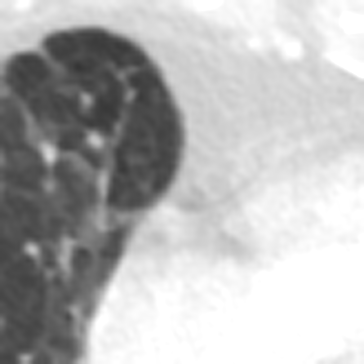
CT of the chest, transverse slice, magnified, lung window settings.
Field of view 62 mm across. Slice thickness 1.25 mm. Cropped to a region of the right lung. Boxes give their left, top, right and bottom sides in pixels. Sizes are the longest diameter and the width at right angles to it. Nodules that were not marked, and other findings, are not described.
{"findings": "This slice shows two pulmonary nodules. (1) 0.3 x 0.2 cm nodule in the right lung, within left=84, top=98, right=95, bottom=116. (2) 0.3 x 0.3 cm nodule in the right lung, within left=89, top=133, right=104, bottom=150.", "impression": "Multiple pulmonary nodules, up to 0.3 cm here."}